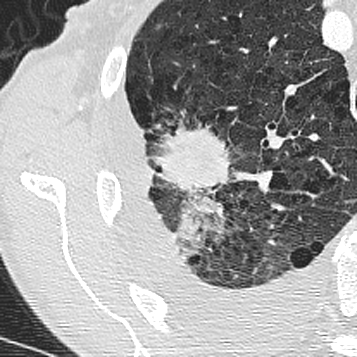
Chest CT, series of five enlarged axial images, cranial to caudal, lung window.
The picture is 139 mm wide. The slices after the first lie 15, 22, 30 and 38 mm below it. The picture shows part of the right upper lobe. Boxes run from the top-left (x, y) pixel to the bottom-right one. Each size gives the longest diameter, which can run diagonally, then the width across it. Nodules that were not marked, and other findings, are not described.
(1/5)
This slice shows a solid lung mass of about 55 x 31 mm in the right upper lobe. Position: (147, 119) to (228, 259).
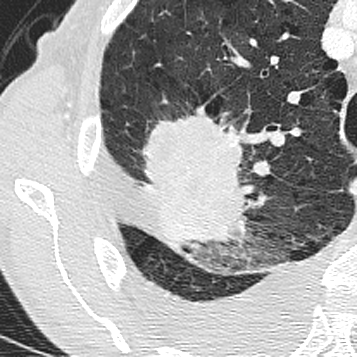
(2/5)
A solid lung mass is seen in the right upper lobe; it measures about 60 x 48 mm on this slice. It lies within (143, 109) to (249, 258).
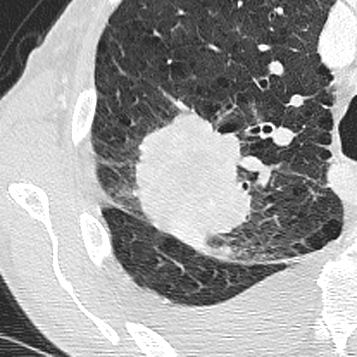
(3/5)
A solid lung mass is seen in the right upper lobe; it measures about 63 x 45 mm on this slice. It is of uniform soft-tissue density and hides the vessels within it. Position: (135, 110) to (251, 261).
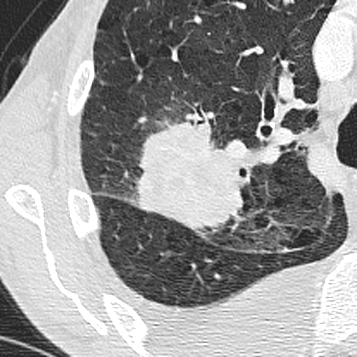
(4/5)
There is a solid lung mass in the right upper lobe, measuring about 52 x 44 mm. It lies within (140, 122) to (261, 230).
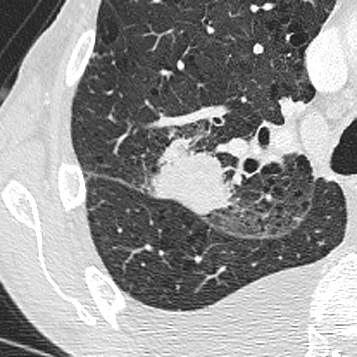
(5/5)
Solid lung mass in the right upper lobe, about 35 x 29 mm. It is larger on the slices above. It lies within (152, 135) to (234, 216).
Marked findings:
Solid lung mass in the right upper lobe, up to 63 mm on these images.